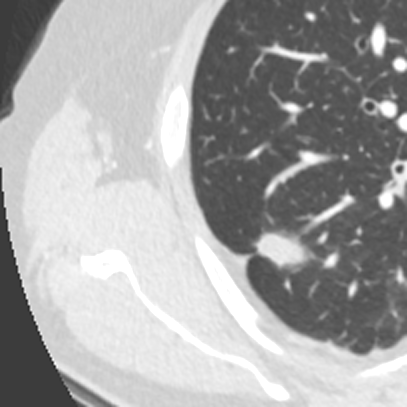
Thoracic CT, series of seven enlarged axial images, cranial to caudal, lung window (level -600, width 1600 HU).
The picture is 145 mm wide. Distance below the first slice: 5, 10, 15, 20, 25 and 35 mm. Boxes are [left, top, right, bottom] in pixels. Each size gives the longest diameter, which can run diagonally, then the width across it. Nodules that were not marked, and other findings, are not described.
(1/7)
Solid nodule in the lung, about 16 by 10 mm. Its bounding box is [259, 235, 302, 266].
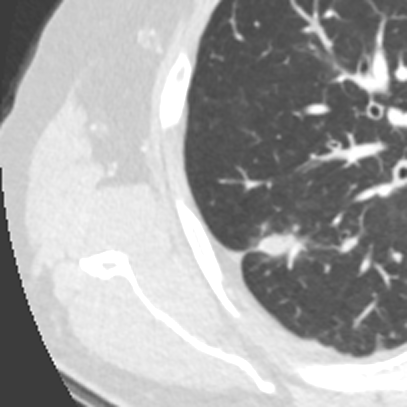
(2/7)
There is a solid nodule in the lung, measuring about 14 by 8 mm. It lies within [259, 235, 296, 256].
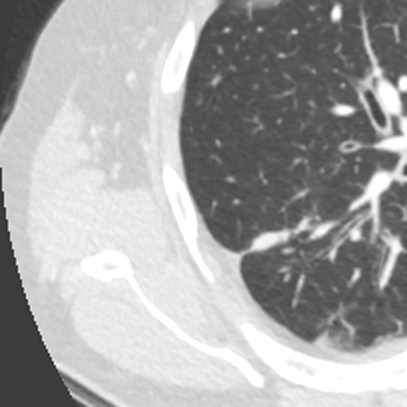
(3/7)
A solid nodule is seen in the lung; it measures about 12 by 5 mm on this slice. Location on the image: [253, 234, 282, 250].
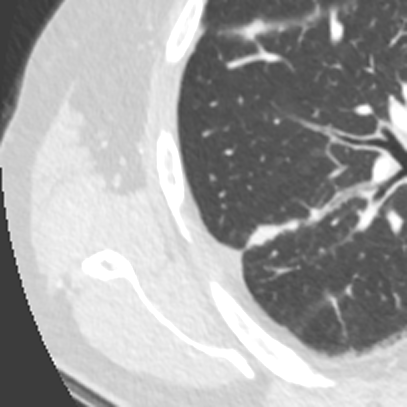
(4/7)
A solid nodule is seen in the lung; it measures about 13 by 5 mm on this slice. Location on the image: [250, 227, 282, 246].
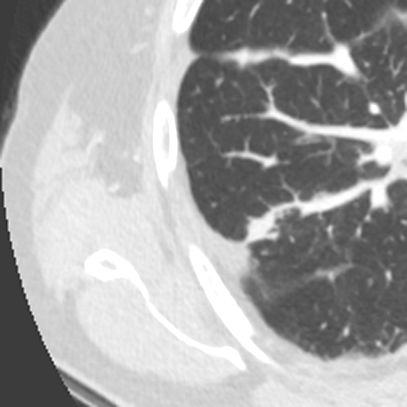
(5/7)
This slice shows a solid nodule of about 12 by 7 mm in the lung. Location on the image: [250, 213, 274, 240].
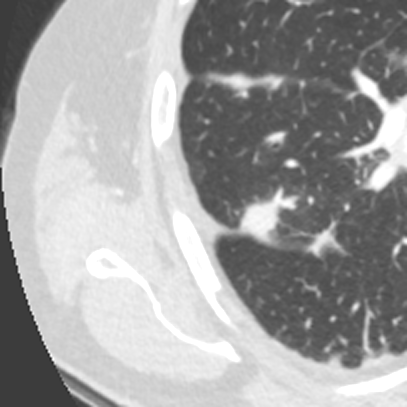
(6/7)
This slice shows a solid nodule of about 14 by 13 mm in the lung. Position: [242, 205, 276, 240].
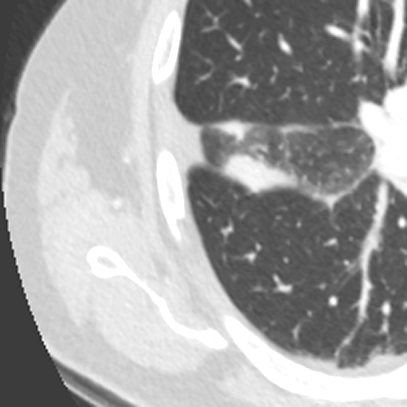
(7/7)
Two nodules are seen on this slice. (1) Solid nodule, 8 by 5 mm, within [222, 124, 244, 139]. (2) 22 by 12 mm solid nodule, within [226, 156, 286, 190].
Impression: Multiple pulmonary nodules.